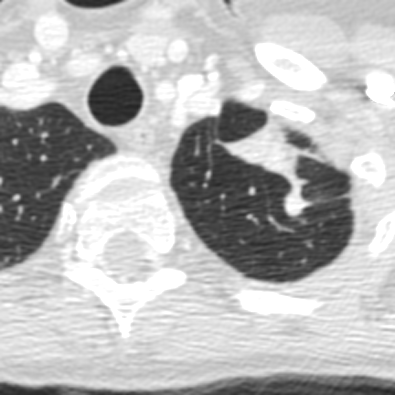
CT of the lungs, eight enlarged axial slices from top to bottom, lung window (level -500, width 1500 HU).
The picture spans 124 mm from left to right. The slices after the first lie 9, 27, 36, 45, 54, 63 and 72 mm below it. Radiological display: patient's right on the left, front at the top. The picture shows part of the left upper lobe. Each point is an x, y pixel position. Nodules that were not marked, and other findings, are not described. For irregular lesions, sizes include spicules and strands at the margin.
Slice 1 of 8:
This slice shows a solid mass of about 31 by 20 mm in the left upper lobe. This slice passes near its upper edge.
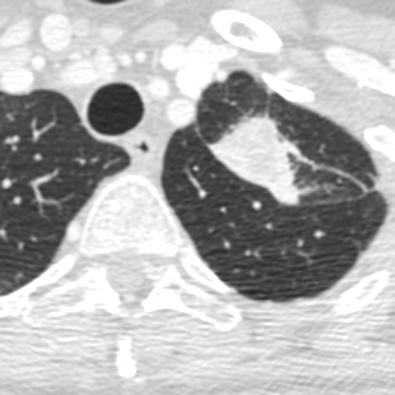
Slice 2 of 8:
A solid mass is seen in the left upper lobe; it measures about 32 by 20 mm on this slice. It is larger on the slices below.
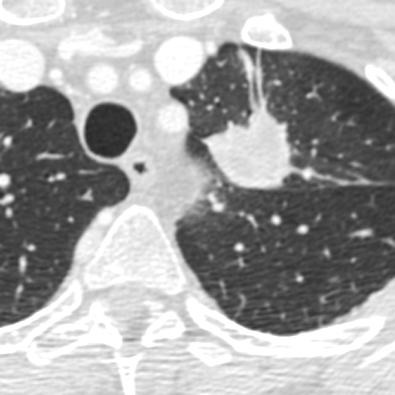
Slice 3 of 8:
This slice shows a solid mass of about 29 by 28 mm in the left upper lobe.
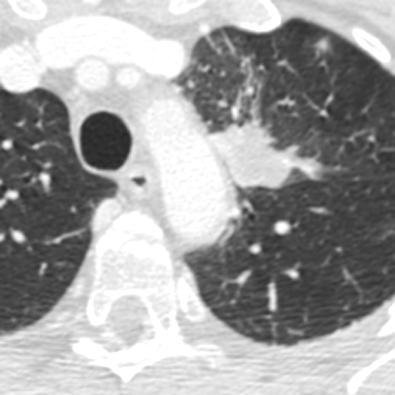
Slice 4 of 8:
Two lesions are seen on this slice. (1) 36 by 20 mm solid mass in the left upper lobe, at (247, 152). (2) 3 mm pulmonary nodule in the left lung, subpleural, at (324, 44).
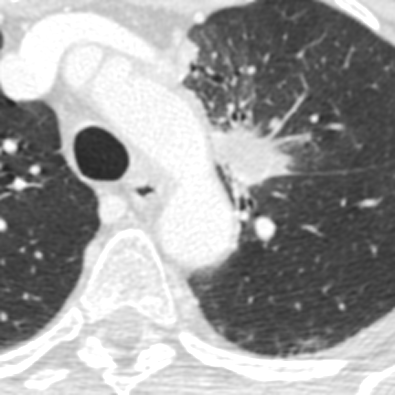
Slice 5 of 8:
This slice shows a solid mass of about 26 by 19 mm in the left upper lobe. It is larger on the slices below.
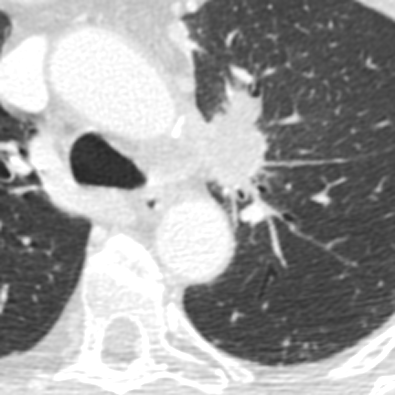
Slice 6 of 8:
There is a solid mass in the left upper lobe, measuring about 31 by 25 mm.
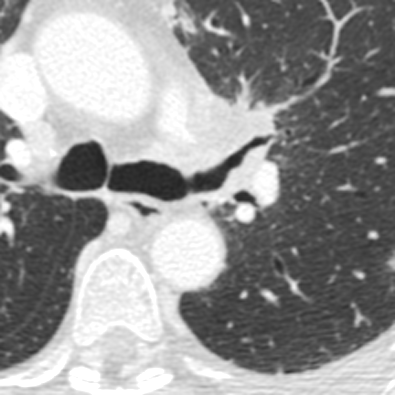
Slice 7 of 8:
A solid mass is seen in the left upper lobe; it measures about 31 by 24 mm in its largest part on this slice. On this slice it appears as two separate parts.
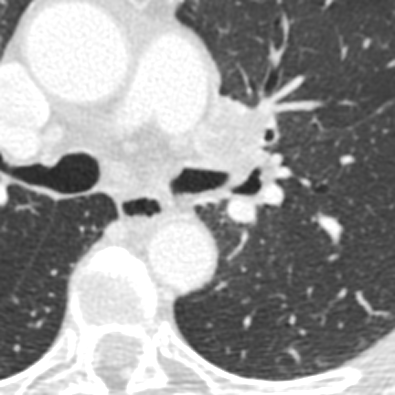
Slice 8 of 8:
There is a solid mass in the left upper lobe, measuring about 27 by 25 mm. It is larger on the slices above.
Impression: Two lesions are seen on these slices in the left lung.